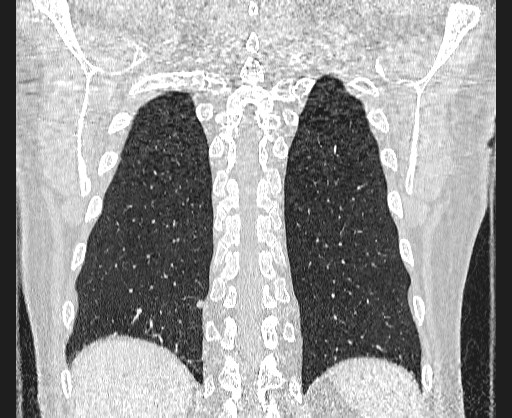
CT of the lungs, contrast-enhanced, coronal reformatted image, lung window settings.
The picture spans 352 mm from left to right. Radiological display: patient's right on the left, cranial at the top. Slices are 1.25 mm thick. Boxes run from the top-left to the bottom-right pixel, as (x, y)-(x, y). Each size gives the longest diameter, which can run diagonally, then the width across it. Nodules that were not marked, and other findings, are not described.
A solid pulmonary nodule is seen in the right lower lobe; it measures about 6 mm on this plane. It lies within (197, 300)-(203, 308).